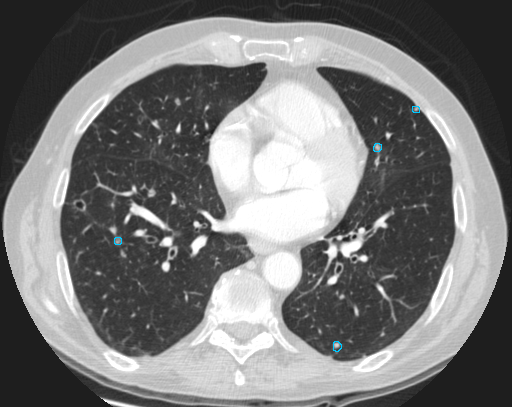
CT of the lungs with intravenous contrast, axial image, lung window.
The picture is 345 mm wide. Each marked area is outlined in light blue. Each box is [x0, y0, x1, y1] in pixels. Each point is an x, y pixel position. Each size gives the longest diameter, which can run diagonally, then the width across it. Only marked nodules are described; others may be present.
There are four pulmonary nodules on this slice. (1) Nodule, 0.4 x 0.4 cm, in the right lower zone, at (117, 240). (2) Nodule, 0.6 x 0.5 cm, in the left lower lung, posteriorly, close to the pleura, within [334, 342, 340, 350]. (3) 0.5 x 0.4 cm nodule in the lower zone of the left lung, anteriorly, within [374, 144, 380, 150]. (4) 0.4 x 0.4 cm nodule in the left lower lung, anteriorly, against the costal pleura, at (415, 109).